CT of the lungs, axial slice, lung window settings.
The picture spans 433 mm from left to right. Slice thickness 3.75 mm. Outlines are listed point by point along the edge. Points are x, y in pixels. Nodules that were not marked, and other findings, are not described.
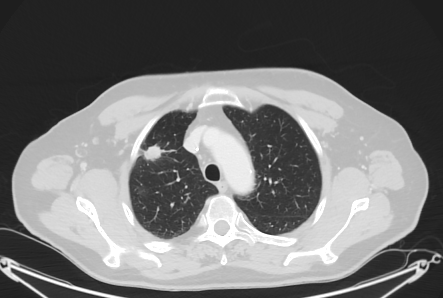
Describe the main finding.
This slice shows a solid nodule of about 1.6 x 1.2 cm in the right upper zone, close to the pleura.
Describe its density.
It is of uniform soft-tissue density and hides the vessels within it.
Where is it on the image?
Its edge follows (159, 148) (155, 146) (150, 147) (147, 151) (144, 151) (145, 156) (147, 158) (158, 156) (160, 152).